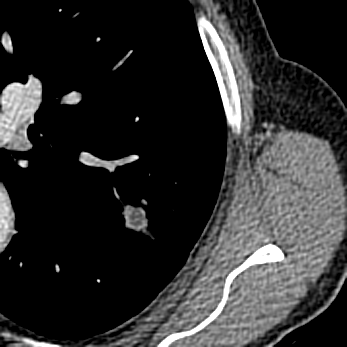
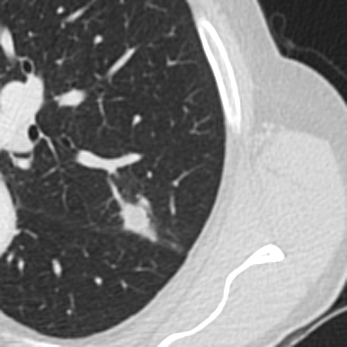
Chest CT, one nodule in several planes.
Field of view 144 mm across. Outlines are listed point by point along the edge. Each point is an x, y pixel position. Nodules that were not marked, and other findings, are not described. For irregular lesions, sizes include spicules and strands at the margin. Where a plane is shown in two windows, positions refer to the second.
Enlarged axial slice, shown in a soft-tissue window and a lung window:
A solid nodule is seen in the lung; it measures about 2.2 x 1.6 cm on this slice. It is of uniform soft-tissue density and hides the vessels within it. Its outline runs through (123, 203) (123, 228) (135, 231) (151, 241) (157, 242) (159, 229) (155, 223) (155, 213) (151, 203) (143, 199) (134, 203).
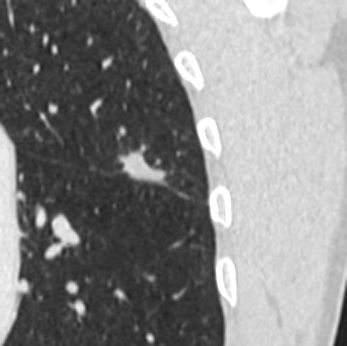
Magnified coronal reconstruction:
This plane shows a cluster of touching nodules or irregular nodule of about 2.2 x 1.4 cm in the lung. Outline: (119, 155) (123, 173) (138, 182) (163, 182) (167, 176) (166, 171) (157, 171) (146, 162) (143, 149) (134, 151) (127, 156).
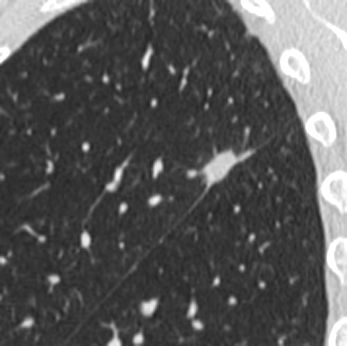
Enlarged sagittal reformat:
A solid nodule is seen in the lung; it measures about 2.4 x 1.1 cm on this plane. Outline: (254, 150) (243, 149) (239, 154) (233, 151) (215, 154) (210, 162) (203, 167) (206, 174) (205, 180) (207, 182) (221, 181) (233, 165) (242, 162).
Impression: Solid nodule in the lung. It measures 2.2 x 1.6 cm on its widest slice and 14 mm from top to bottom, volume about 2 mL.